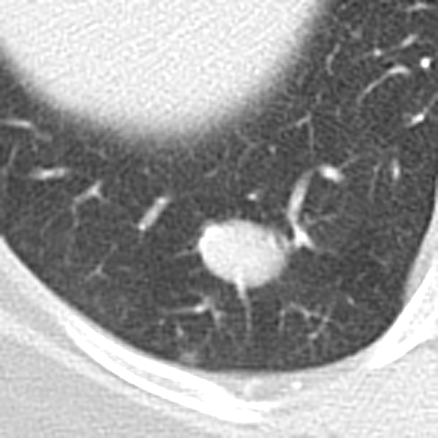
Thoracic CT, magnified axial image, lung window settings.
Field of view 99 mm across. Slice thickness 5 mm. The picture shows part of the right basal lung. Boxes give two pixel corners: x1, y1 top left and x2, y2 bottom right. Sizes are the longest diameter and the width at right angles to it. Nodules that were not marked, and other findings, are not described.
Description: An oval solid nodule is seen in the right basal zone, away from the chest wall; it measures about 2.1 x 1.6 cm on this slice. It is of uniform soft-tissue density and hides the vessels within it. Position: x1=200 y1=218 x2=289 y2=292.
IMPRESSION: Right basal zone: solid nodule, 2.1 cm.